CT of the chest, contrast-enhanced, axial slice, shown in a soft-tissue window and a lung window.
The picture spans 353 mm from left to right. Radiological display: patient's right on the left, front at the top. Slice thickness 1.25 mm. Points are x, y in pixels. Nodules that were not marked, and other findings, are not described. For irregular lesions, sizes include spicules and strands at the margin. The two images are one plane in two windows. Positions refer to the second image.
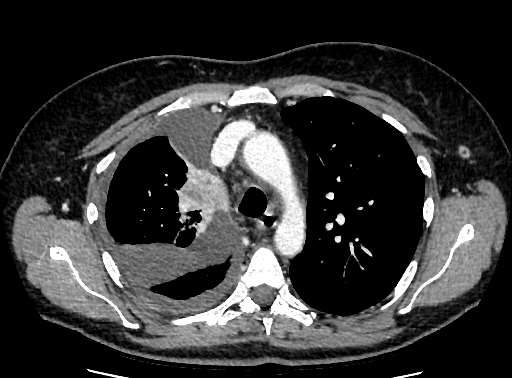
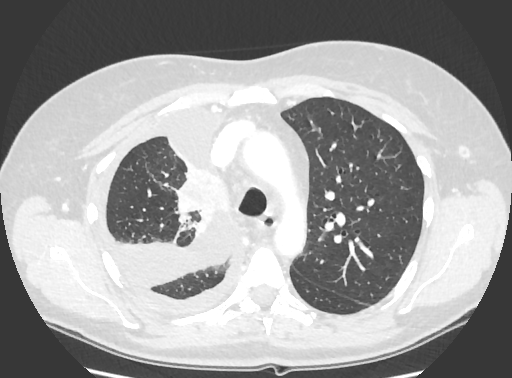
Findings: There is a solid lung mass in the right upper lobe, against the mediastinum or hilum, measuring about 51 by 35 mm. It is of uniform soft-tissue density and hides the vessels within it. It is of soft-tissue attenuation, about 100 HU. It lies at (204, 192).
Summary: Solid lung mass in the right upper lobe, 51 mm. A lung mass over 3 cm is treated as cancer until proven otherwise and usually needs PET/CT and tissue sampling.